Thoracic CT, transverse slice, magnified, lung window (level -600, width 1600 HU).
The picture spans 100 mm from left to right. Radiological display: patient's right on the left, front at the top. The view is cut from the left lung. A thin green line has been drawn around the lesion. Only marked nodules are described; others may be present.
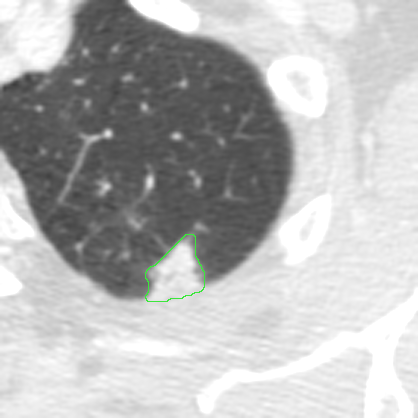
Findings: This slice shows a solid pulmonary nodule of about 1.8 x 1.3 cm in the left lung, against the costal pleura.